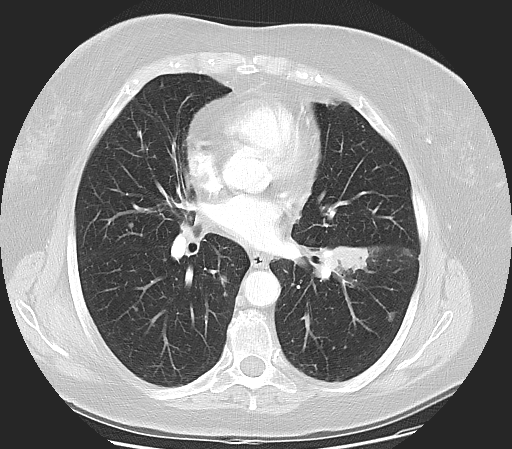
Thoracic CT with intravenous contrast, transverse slice, lung window (level -500, width 1500 HU).
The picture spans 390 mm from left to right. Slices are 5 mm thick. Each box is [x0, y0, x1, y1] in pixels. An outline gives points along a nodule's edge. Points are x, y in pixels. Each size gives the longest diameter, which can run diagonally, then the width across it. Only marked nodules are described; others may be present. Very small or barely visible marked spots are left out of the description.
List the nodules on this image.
At least five lesions are seen on this slice. (1) 4 mm nodule in the right mid lung, away from the chest wall, at (131, 225). (2) 5 mm nodule in the mid zone of the right lung, anteriorly, away from the chest wall, at (139, 134). (3) Nodule, 3 mm, in the left lung, posterior, away from the chest wall, at (334, 348). (4) Solid mass, 32 by 22 mm, in the left lung, outline 328,262 330,267 335,269 338,267 339,261 344,269 350,268 354,272 358,268 366,267 367,263 365,260 368,258 367,249 341,247 332,252. (5) Nodule, 7 by 5 mm, in the left lung, posteriorly, close to the pleura, within [389, 314, 395, 322].